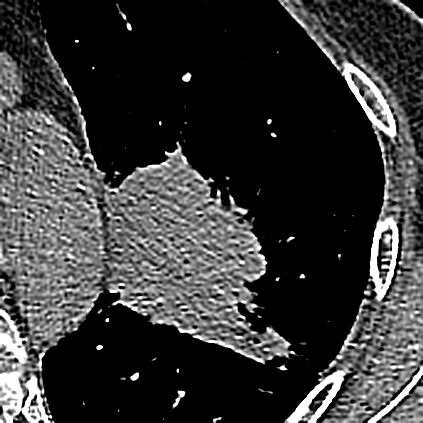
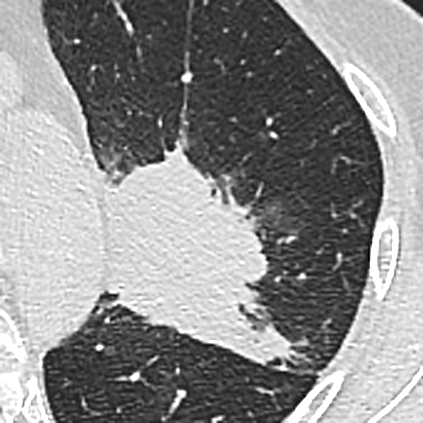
Chest CT, multiplanar views of a mass.
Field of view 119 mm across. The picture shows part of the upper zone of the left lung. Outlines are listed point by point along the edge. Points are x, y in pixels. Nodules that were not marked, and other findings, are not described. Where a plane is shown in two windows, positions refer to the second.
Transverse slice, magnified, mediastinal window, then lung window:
A solid mass is seen in the left upper lung; it measures about 7.1 x 4.6 cm on this slice. On the soft-tissue window it remains visible, about 30 HU. Outline: 105,184 102,284 119,292 114,305 257,362 291,352 238,307 254,312 243,280 267,263 253,225 236,220 247,210 230,195 222,208 180,144.
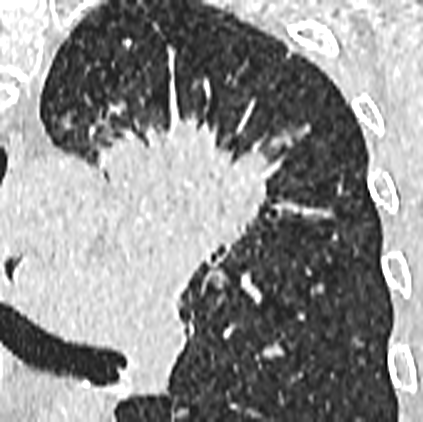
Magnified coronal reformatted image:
This plane shows a solid mass of about 5.3 x 4.4 cm in the left upper zone. Its outline runs through 274,166 232,164 200,124 150,133 147,146 128,138 99,147 114,264 149,279 184,279 237,238.
Conclusion: Solid mass in the left upper lung. It has a volume of about 53 mL and a craniocaudal extent of 44 mm.